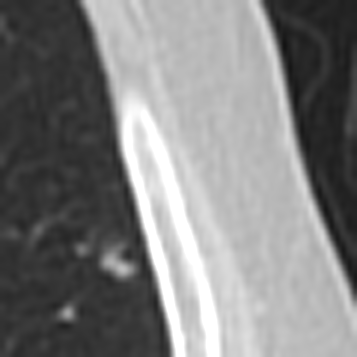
CT of the chest, series of three enlarged axial images, cranial to caudal, lung window settings.
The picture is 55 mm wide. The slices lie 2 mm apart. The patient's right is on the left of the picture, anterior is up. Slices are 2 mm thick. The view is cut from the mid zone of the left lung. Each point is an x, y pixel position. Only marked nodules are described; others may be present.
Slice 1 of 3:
A solid nodule is seen in the left mid lung; it measures about 6 by 4 mm on this slice. Position: (121, 269).
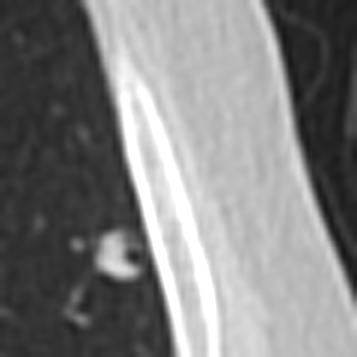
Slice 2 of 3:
There is a solid nodule in the mid zone of the left lung, in contact with the chest wall pleura, measuring about 8 by 6 mm. Location on the image: (116, 263).
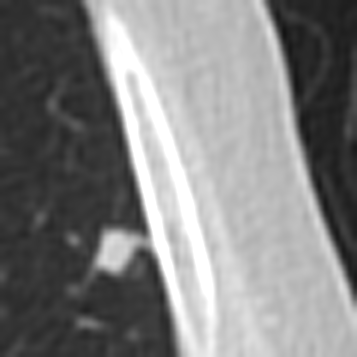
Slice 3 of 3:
Solid nodule in the mid zone of the left lung, against the costal pleura, about 7 by 5 mm. It is dense throughout, with no ground-glass part. Position: (116, 254).
IMPRESSION: Solid nodule in the left mid zone. It is 8 by 6 mm at its widest and spans 8 mm craniocaudally.